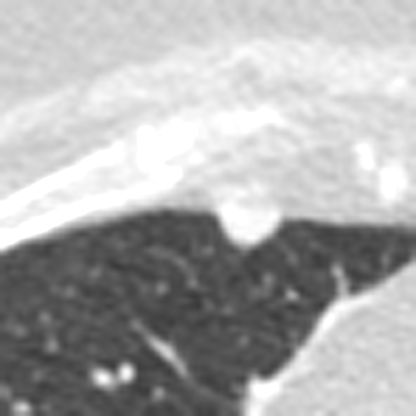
CT of the chest, three enlarged axial slices from top to bottom, lung window.
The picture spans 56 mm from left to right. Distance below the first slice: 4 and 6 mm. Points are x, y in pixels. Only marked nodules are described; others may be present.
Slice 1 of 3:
This slice shows a solid nodule of about 10 by 5 mm in the lung. It lies at (249, 232).
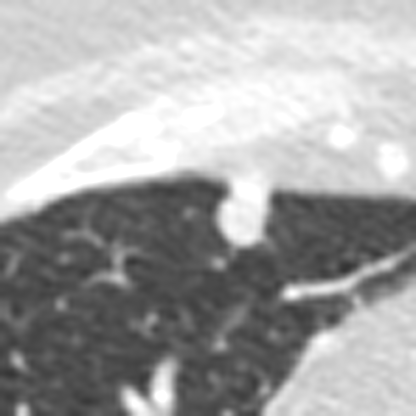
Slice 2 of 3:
A solid nodule is seen in the lung, against the costal pleura; it measures about 9 by 7 mm on this slice. Location on the image: (244, 221).
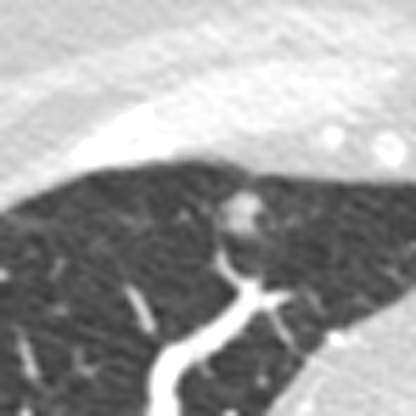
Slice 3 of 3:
A solid nodule is seen in the lung; it measures about 6 mm on this slice. This slice passes near its lower edge. It lies at (243, 216).
Impression: Solid nodule in the lung. It has a volume of about 320 mm³ and a craniocaudal extent of 8 mm.